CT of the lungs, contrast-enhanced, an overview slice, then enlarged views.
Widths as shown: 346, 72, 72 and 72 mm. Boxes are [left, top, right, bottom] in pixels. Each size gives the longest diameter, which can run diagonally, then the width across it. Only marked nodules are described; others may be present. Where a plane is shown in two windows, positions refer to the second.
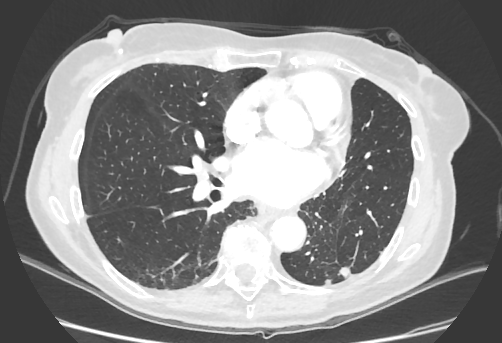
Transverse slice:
There are two pulmonary nodules on this slice. (1) 5 mm nodule in the left lung, posterior, in contact with the chest wall pleura, within [325, 279, 331, 284]. (2) 10 x 8 mm solid nodule in the mid zone of the left lung, posterior, within [338, 267, 351, 278].
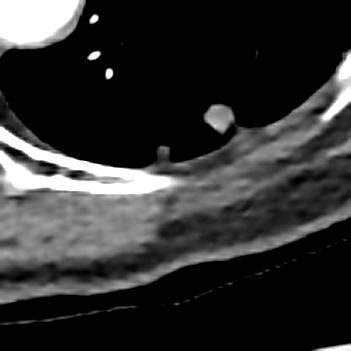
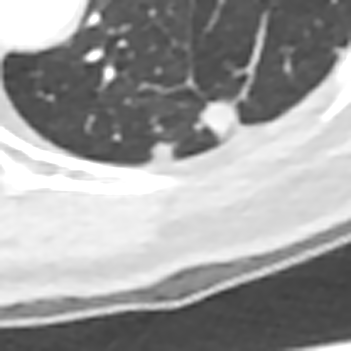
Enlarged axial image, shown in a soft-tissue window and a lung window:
There are two pulmonary nodules on this slice. (1) Nodule, 5 mm, abutting the pleura, within [152, 142, 175, 161]. (2) Solid nodule, 10 x 8 mm, within [196, 101, 242, 141].
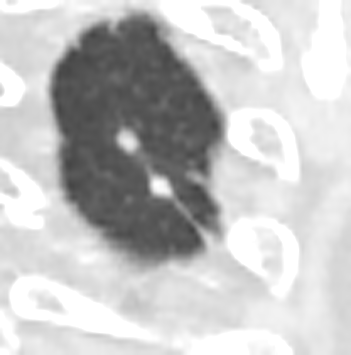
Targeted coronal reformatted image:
Two nodules are seen on this plane. (1) 5 mm nodule, within [117, 129, 138, 149]. (2) Nodule, 6 mm, within [150, 171, 174, 195].
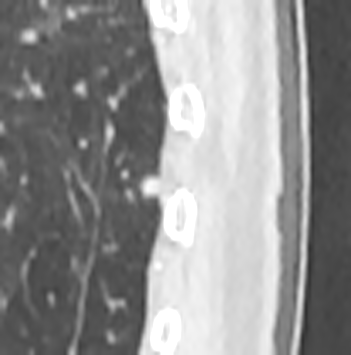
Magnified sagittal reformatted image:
Nodule in the lung, about 5 mm. Position: [142, 171, 160, 195].
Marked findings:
Multiple pulmonary nodules in the left lung.